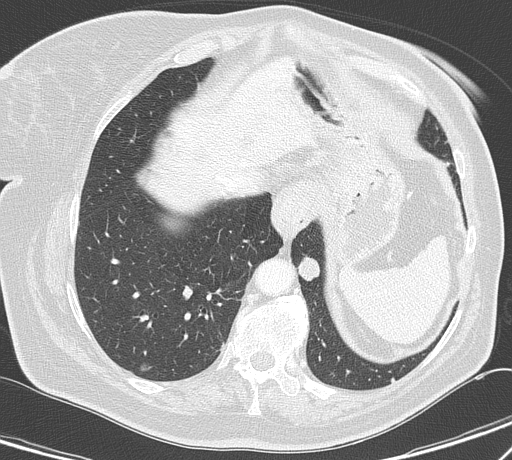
CT of the chest, an overview slice, then enlarged views.
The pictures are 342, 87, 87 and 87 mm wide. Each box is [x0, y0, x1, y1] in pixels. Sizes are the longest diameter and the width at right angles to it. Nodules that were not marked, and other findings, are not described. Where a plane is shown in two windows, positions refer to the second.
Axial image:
There are two pulmonary nodules on this slice. (1) 7 x 5 mm solid nodule in the right lower lobe, posterior, within [140, 364, 150, 371]. (2) Solid nodule, 17 x 15 mm, in the left lower lobe, within [299, 256, 320, 281].
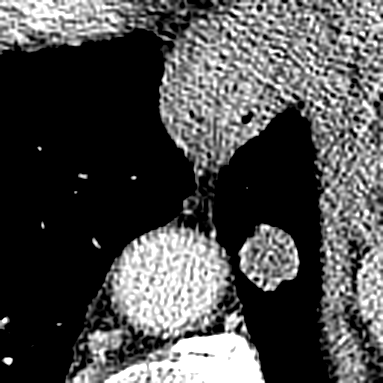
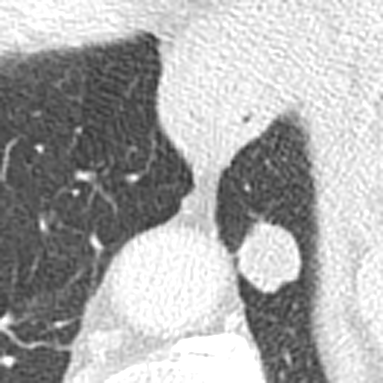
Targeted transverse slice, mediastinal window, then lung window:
This slice shows a rounded solid nodule of about 17 x 15 mm in the lung. It is of soft-tissue attenuation, about 40 HU. Its bounding box is [240, 219, 303, 294].
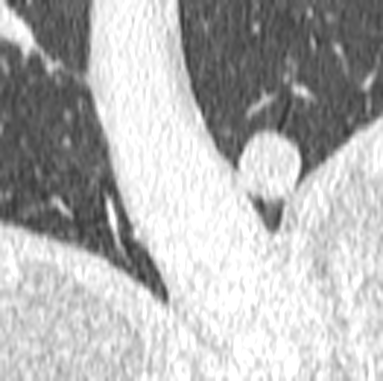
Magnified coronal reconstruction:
There is a solid nodule in the lung, measuring about 17 x 16 mm. Location on the image: [239, 131, 302, 200].
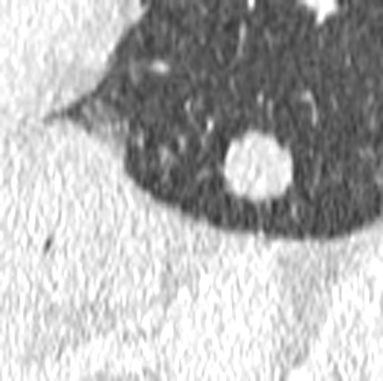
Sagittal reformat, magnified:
There is a round solid nodule in the lung, measuring about 18 x 16 mm. Location on the image: [224, 131, 294, 200].
IMPRESSION: These slices show multiple nodules in both lungs.